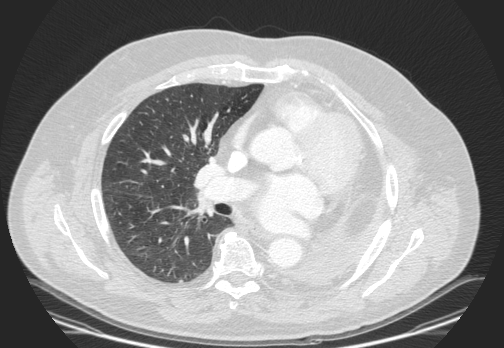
CT of the chest, contrast-enhanced, six axial slices from top to bottom, lung window (level -500, width 1500 HU).
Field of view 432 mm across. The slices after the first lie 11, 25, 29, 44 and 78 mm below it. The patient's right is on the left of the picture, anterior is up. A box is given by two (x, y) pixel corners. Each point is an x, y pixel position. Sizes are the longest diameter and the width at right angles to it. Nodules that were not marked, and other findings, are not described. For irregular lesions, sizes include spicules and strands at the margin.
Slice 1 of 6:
A nodule is seen in the lung, posteriorly, abutting the pleura; it measures about 0.5 x 0.3 cm on this slice. Location on the image: (181, 281).
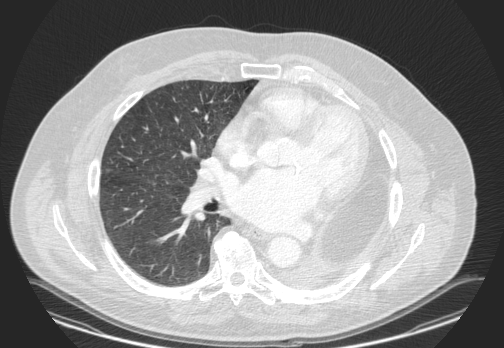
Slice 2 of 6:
There is a nodule in the right lung, peripheral, measuring about 0.5 x 0.5 cm. Location on the image: (108, 170).
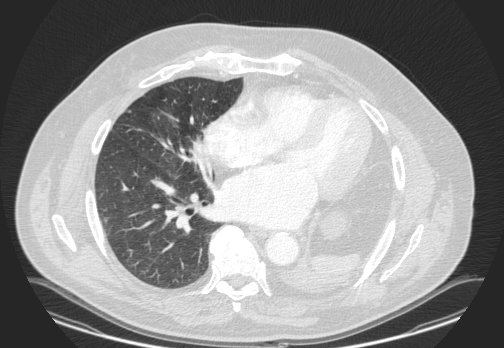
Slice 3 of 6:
This slice shows a solid mass of about 3.4 x 1.1 cm in the lung, anteriorly. It is larger on the slices below. Position: (194, 135)-(210, 172).
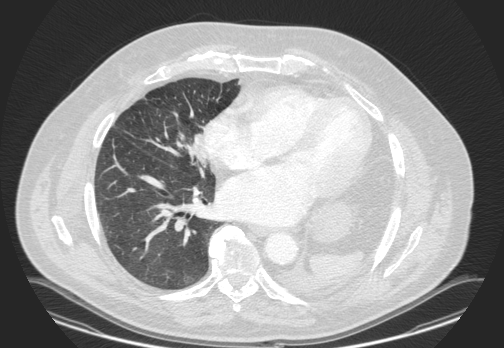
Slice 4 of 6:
There is a solid mass in the lung, anterior, measuring about 3.1 x 1.5 cm. It is larger on the slices below. Position: (189, 133)-(208, 168).
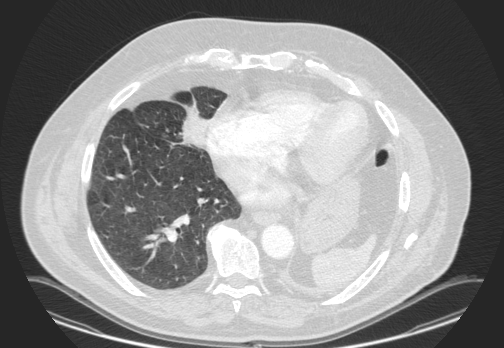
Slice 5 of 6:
This slice shows a solid mass of about 4.5 x 2.8 cm in the lung, anterior. It lies within (181, 98)-(210, 150).
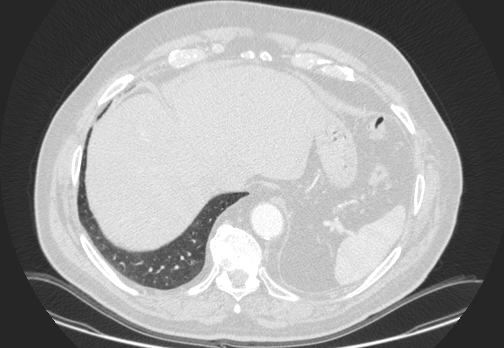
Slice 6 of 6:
No marked nodule on this slice.
Impression: These slices show three lesions.